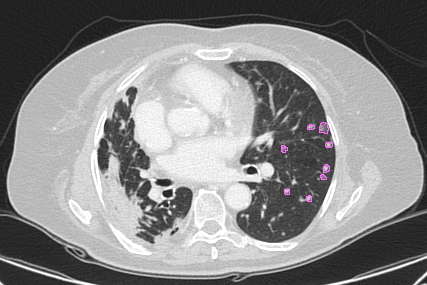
Chest CT, axial image at the level of the middle lung zones, lung window (level -450, width 1500 HU).
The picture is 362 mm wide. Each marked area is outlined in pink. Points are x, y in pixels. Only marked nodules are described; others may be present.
Findings: This slice shows at least eight nodules. (1) Irregular nodule or cluster of touching nodules, 5 mm, in the left mid zone, surrounded by aerated lung, at (284, 148). (2) Nodule, 4 mm, in the left mid lung, posteriorly, at (286, 191). (3) 4 mm nodule in the mid zone of the left lung, posteriorly, at (308, 198). (4) 4 mm nodule in the left mid zone, at (310, 127). (5) Nodule, 8 mm, in the left mid lung, against the costal pleura, at (323, 127). (6) 4 mm nodule in the mid zone of the left lung, at (322, 176). (7) 6 by 4 mm nodule in the left mid lung, close to the pleura, at (326, 167). (8) Nodule, 5 mm, in the left mid zone, at (328, 144).
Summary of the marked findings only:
Multiple pulmonary nodules in the left lung, up to 8 mm here.